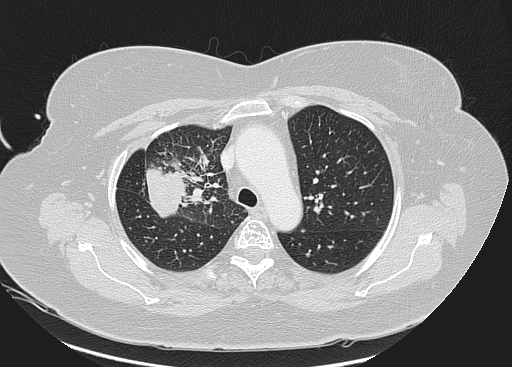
CT of the lungs with intravenous contrast, six axial slices from top to bottom, lung window (level -450, width 1500 HU).
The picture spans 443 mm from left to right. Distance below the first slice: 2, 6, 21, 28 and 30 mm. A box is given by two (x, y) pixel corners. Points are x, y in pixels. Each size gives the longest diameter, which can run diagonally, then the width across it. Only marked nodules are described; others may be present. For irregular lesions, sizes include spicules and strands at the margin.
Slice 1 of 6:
This slice shows five pulmonary lesions. (1) Nodule, 4 mm, in the right upper zone, peripheral, at (130, 228). (2) 51 x 42 mm solid lung mass in the right lung, within (147, 163)-(187, 219). (3) Nodule, 4 mm, in the right upper lung, at (233, 222). (4) 4 mm nodule in the left upper zone, posteriorly, at (303, 231). (5) Nodule, 6 mm, in the upper zone of the left lung, posteriorly, peripheral, at (308, 254).
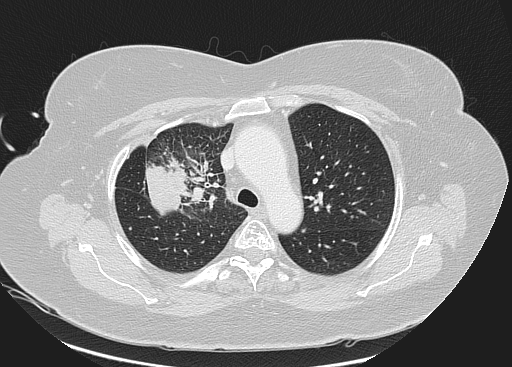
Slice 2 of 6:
This slice shows three pulmonary lesions. (1) 4 mm nodule in the upper zone of the right lung, subpleural, at (130, 228). (2) Solid lung mass, 53 x 42 mm, in the right lung, within (145, 156)-(189, 216). (3) 6 mm nodule in the left upper lung, posteriorly, within (301, 229)-(307, 233).
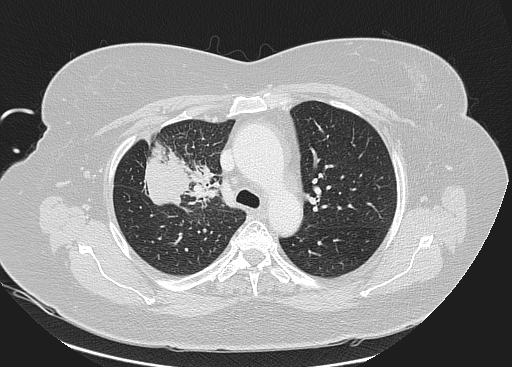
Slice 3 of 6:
This slice shows two pulmonary lesions. (1) 61 x 40 mm solid lung mass in the right lung, within (147, 141)-(191, 206). (2) 5 mm nodule in the upper zone of the right lung, surrounded by aerated lung, at (205, 231).
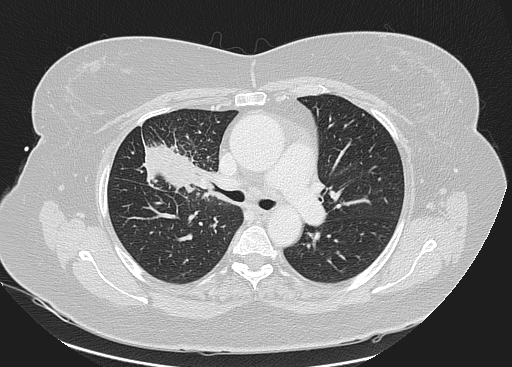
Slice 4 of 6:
There are two pulmonary lesions on this slice. (1) 54 x 38 mm solid lung mass in the right lung, within (146, 145)-(198, 189). (2) Nodule, 6 mm, in the mid zone of the left lung, posteriorly, away from the chest wall, at (339, 252).
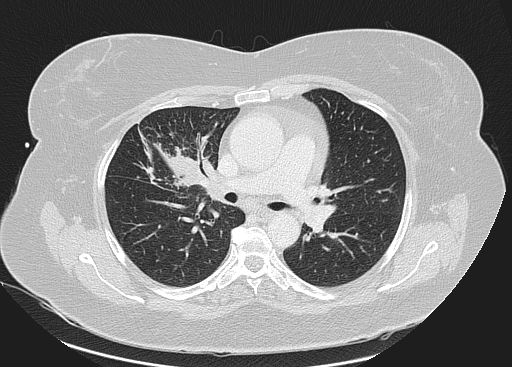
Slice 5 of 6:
At least three lesions are seen on this slice. (1) Irregular mass or group of merging nodules, 41 x 30 mm, in the right lung, within (163, 147)-(204, 187). (2) Nodule, 5 mm, in the mid zone of the left lung, posteriorly, surrounded by aerated lung, at (344, 251). (3) Nodule, 5 mm, in the mid zone of the left lung, away from the chest wall, at (368, 161).
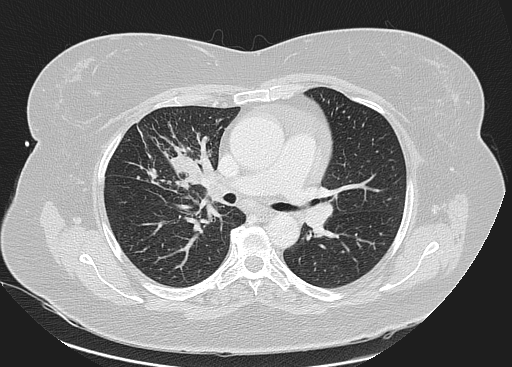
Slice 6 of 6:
This slice shows at least three lesions. (1) Irregular mass or group of merging nodules, 40 x 25 mm, in the right lung, within (165, 147)-(202, 188). (2) 4 mm nodule in the mid zone of the left lung, posterior, surrounded by aerated lung, at (342, 252). (3) Nodule, 4 mm, in the left mid zone, at (368, 161).
Impression: These slices show multiple lesions in both lungs.